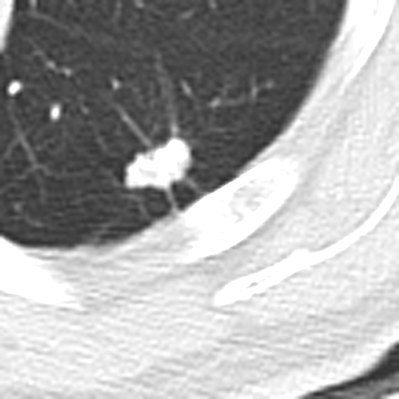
Chest CT, magnified axial image, lung window (level -600, width 1500 HU).
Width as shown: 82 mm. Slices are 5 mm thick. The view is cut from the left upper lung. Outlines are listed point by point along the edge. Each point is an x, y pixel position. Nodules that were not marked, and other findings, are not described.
On this image: This slice shows a solid nodule of about 16 x 10 mm in the left upper zone, peripheral. It is dense throughout, with no ground-glass part. Its outline runs through (189, 144) (183, 139) (167, 139) (137, 154) (128, 163) (128, 187) (169, 193) (181, 185) (193, 169).
IMPRESSION: Upper zone of the left lung: solid nodule, 16 mm.